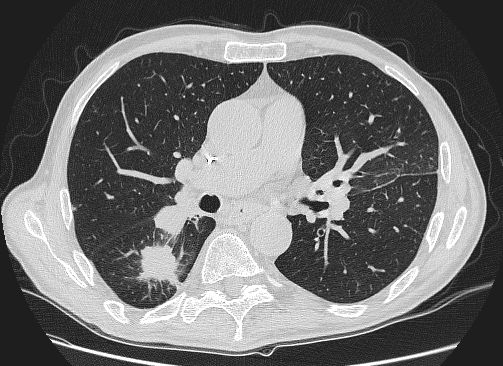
Chest CT, axial image, lung window (level -450, width 1500 HU).
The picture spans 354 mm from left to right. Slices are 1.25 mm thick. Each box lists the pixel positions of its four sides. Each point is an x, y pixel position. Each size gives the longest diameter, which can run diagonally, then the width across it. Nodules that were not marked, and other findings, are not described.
FINDINGS: There are three pulmonary lesions on this slice. (1) Lung nodule, 0.5 x 0.3 cm, in the right mid lung, at (74, 208). (2) Solid lung mass, 3.7 x 3.3 cm, in the right mid lung, posterior, within left=137, top=245, right=179, bottom=285. (3) 2.2 x 2.1 cm solid lung nodule in the mid zone of the right lung, posterior, within left=155, top=205, right=185, bottom=234.
Impression: Multiple pulmonary lesions in the right lung, up to 3.7 cm here.